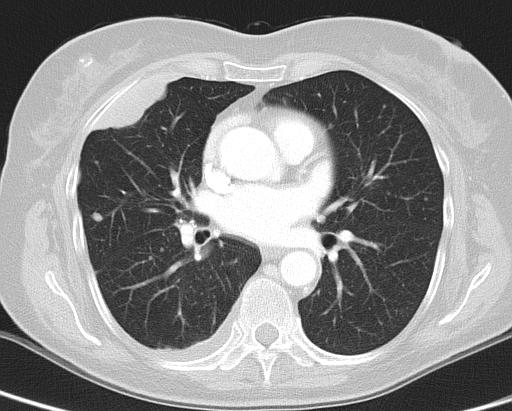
Thoracic CT with intravenous contrast, axial slice, lung window (level -450, width 1500 HU).
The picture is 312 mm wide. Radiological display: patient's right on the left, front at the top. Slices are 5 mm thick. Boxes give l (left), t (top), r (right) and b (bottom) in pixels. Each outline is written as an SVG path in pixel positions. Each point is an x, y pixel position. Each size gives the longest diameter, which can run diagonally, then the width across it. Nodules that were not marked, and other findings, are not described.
Five lesions are seen on this slice. (1) Nodule, 8 x 6 mm, in the right lung, close to the pleura, within l=92, t=211, r=103, b=221. (2) 64 x 20 mm elongated opacity in the right lung, anteriorly, against the costal pleura, outline M181 76H152L132 87L108 110L94 127L92 132L103 131L111 127L132 125L147 109L157 102L164 100L166 97V87Z. (3) 4 mm nodule in the right lung, surrounded by aerated lung, at (151, 258). (4) Nodule, 4 mm, in the right lung, surrounded by aerated lung, at (162, 248). (5) 3 mm nodule in the mid zone of the left lung, close to the pleura, at (425, 198).